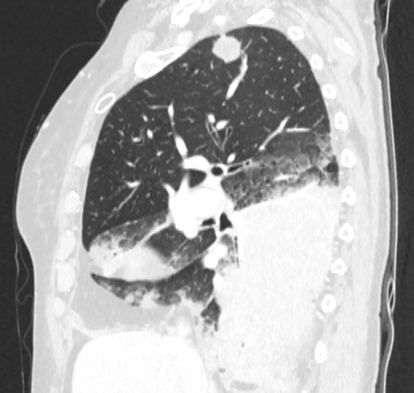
Chest CT with intravenous contrast, sagittal reconstruction, lung window (level -550, width 1400 HU).
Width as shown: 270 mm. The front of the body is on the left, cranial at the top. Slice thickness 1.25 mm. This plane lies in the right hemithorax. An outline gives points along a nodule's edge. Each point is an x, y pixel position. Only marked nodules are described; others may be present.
- Findings: Solid nodule in the right lung, about 19 by 18 mm.
- Position: 220,35 219,39 214,42 214,52 219,57 221,57 224,62 235,60 240,55 240,42 238,42 234,36.